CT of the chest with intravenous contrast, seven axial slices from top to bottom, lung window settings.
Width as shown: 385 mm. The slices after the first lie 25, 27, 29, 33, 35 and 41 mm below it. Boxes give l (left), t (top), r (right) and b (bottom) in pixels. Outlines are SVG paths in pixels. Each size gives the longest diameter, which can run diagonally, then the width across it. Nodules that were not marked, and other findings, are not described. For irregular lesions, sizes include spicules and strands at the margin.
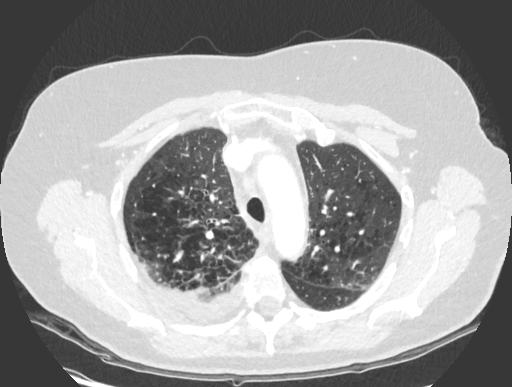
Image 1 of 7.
No marked nodule on this slice.
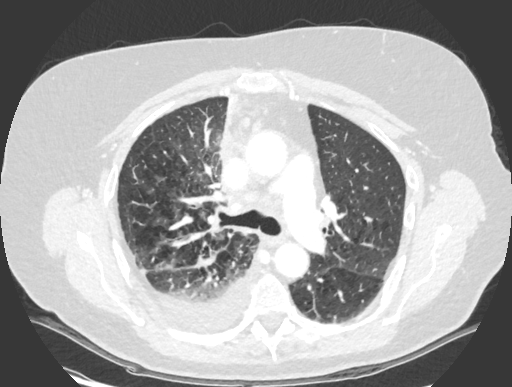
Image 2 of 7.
There is a solid lesion in the right lung, posteriorly, measuring about 18 x 10 mm. Position: l=196, t=252, r=216, b=268.
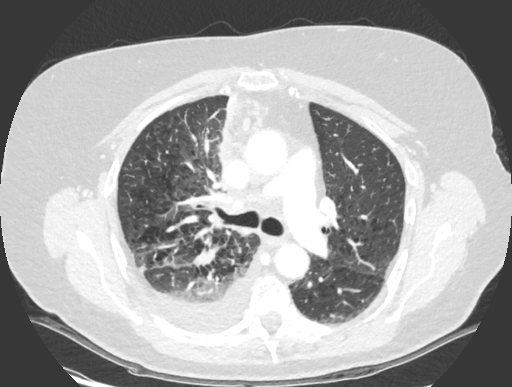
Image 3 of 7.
At this level it is about 22 x 10 mm. Position: l=193, t=248, r=218, b=267.
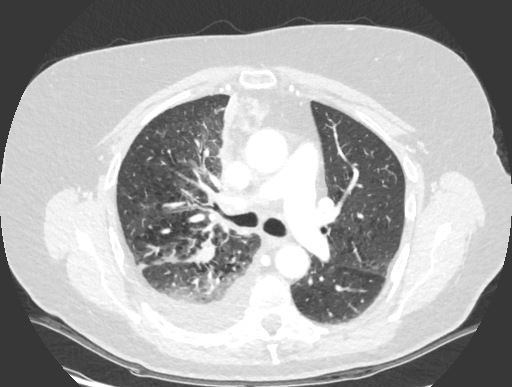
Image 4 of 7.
It measures about 28 x 15 mm on this slice. It lies within l=183, t=239, r=215, b=263.
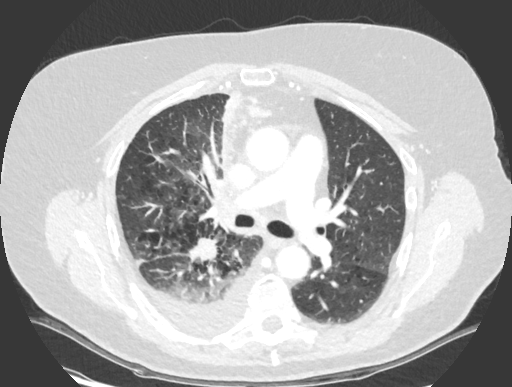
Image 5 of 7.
At this level it is about 24 x 18 mm. Its bounding box is l=190, t=239, r=217, b=263.
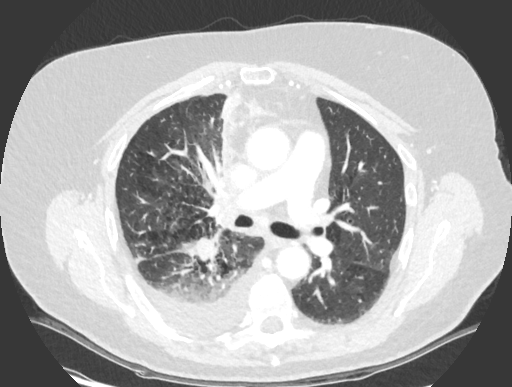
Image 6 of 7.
At this level it is about 32 x 23 mm. It is dense throughout, with no ground-glass part. Its edge follows M220 229L212 239L202 238L186 251L192 256L197 253L204 260L209 257L212 263L208 266L211 270L214 265L213 256L217 249L213 243L217 242Z.
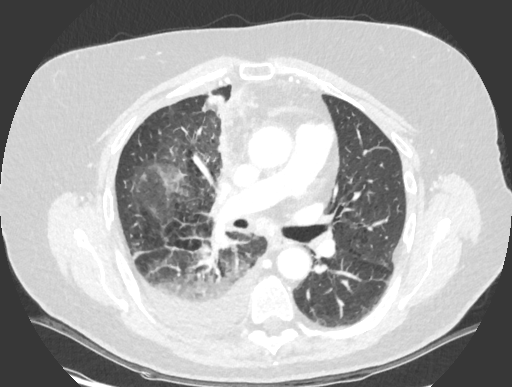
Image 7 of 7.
The lesion measures about 9 mm here. It lies within l=200, t=246, r=211, b=257.
IMPRESSION: Solid lesion in the right lung, up to 32 mm on these images.